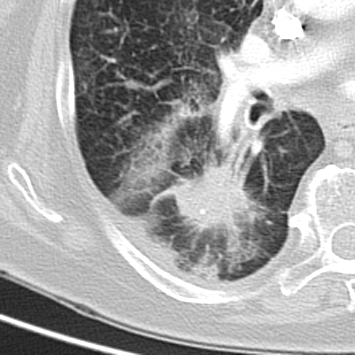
Chest CT, magnified transverse slice, lung window settings.
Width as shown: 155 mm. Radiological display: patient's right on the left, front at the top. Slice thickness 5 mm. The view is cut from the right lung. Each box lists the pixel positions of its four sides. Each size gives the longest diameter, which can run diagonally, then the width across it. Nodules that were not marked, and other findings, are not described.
- Findings: There is a solid mass in the right lung, measuring about 32 x 31 mm.
- Position: Its bounding box is left=179, top=163, right=249, bottom=230.